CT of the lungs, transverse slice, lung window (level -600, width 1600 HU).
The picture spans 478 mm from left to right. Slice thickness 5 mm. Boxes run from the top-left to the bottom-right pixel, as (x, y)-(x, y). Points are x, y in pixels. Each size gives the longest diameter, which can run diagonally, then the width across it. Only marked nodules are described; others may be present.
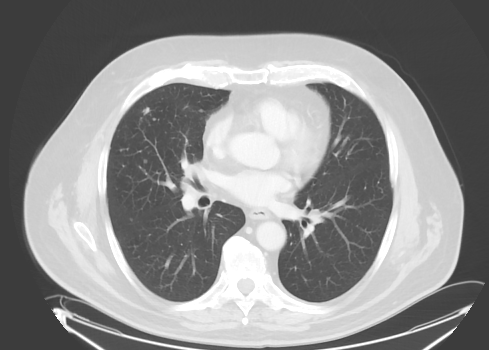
Description: Four nodules are seen on this slice. (1) Nodule, 5 mm, in the right mid zone, surrounded by aerated lung, at (144, 161). (2) Nodule, 10 by 5 mm, in the mid zone of the right lung, anterior, within (144, 107)-(151, 116). (3) Nodule, 4 mm, in the mid zone of the right lung, anterior, surrounded by aerated lung, at (154, 120). (4) Nodule, 5 mm, in the mid zone of the right lung, anteriorly, at (201, 111).
Summary: Four pulmonary nodules in the right lung, the largest 10 mm on this slice.